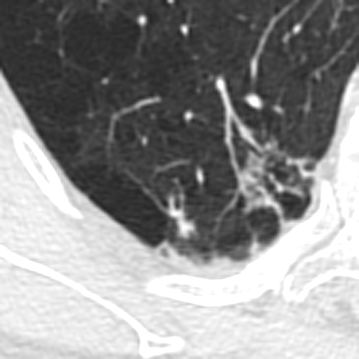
Chest CT, six magnified axial slices from top to bottom, lung window settings.
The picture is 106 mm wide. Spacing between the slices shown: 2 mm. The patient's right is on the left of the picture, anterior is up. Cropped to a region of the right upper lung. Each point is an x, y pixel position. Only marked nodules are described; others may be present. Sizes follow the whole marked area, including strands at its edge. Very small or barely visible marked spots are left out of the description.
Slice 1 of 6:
There is a solid nodule in the upper zone of the right lung, measuring about 9 x 6 mm. It lies at (185, 228).
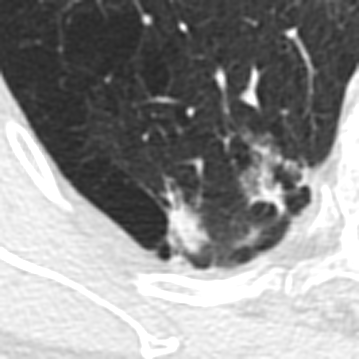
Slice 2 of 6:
At least two nodules are seen on this slice. (1) 18 x 12 mm solid nodule in the right upper lung, at (183, 224). (2) Irregular nodule or cluster of touching nodules, 20 x 15 mm, at (260, 183).
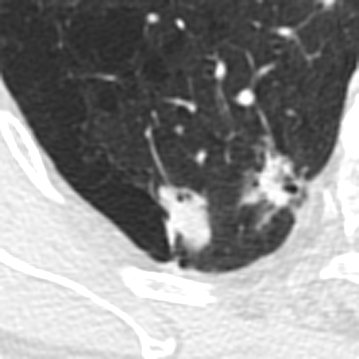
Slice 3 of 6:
This slice shows at least two nodules. (1) 22 x 14 mm solid nodule in the upper zone of the right lung, close to the pleura, at (189, 215). (2) 20 x 16 mm cluster of touching nodules or irregular nodule, at (276, 168).
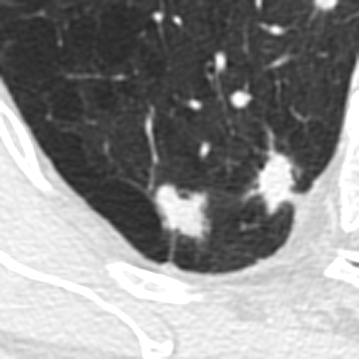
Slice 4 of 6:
At least two nodules are seen on this slice. (1) 20 x 16 mm solid nodule in the upper zone of the right lung, subpleural, at (186, 215). (2) 20 x 12 mm solid nodule, at (277, 180).
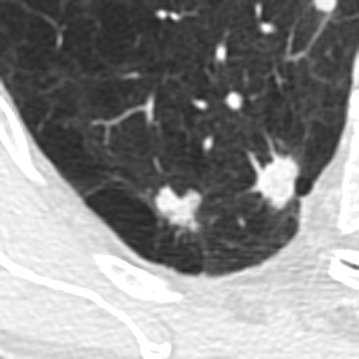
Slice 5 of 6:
At least two nodules are seen on this slice. (1) 18 x 14 mm solid nodule in the upper zone of the right lung, at (181, 208). (2) Solid nodule, 17 x 15 mm, at (278, 182).
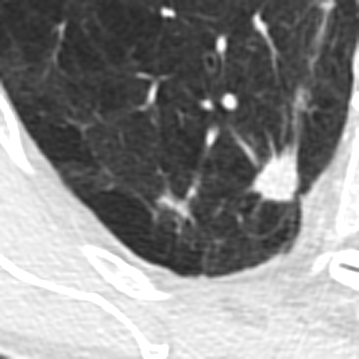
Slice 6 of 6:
This slice shows two pulmonary nodules. (1) Solid nodule, 11 x 5 mm, in the upper zone of the right lung, at (181, 207). (2) 20 x 13 mm solid nodule, at (280, 180).
Summary: Multiple pulmonary nodules.